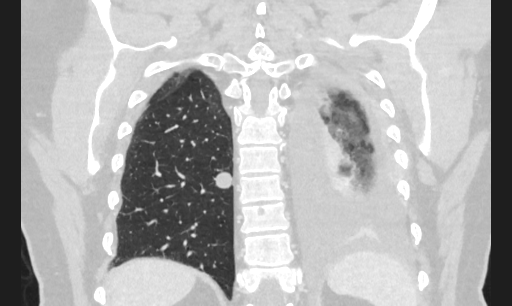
CT of the chest, contrast-enhanced, coronal reformatted image, lung window (level -450, width 1500 HU).
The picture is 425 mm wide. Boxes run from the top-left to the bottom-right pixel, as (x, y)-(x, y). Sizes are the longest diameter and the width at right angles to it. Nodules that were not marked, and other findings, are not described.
There is a round solid nodule in the right lung, measuring about 16 x 15 mm. Its bounding box is (214, 172)-(232, 188).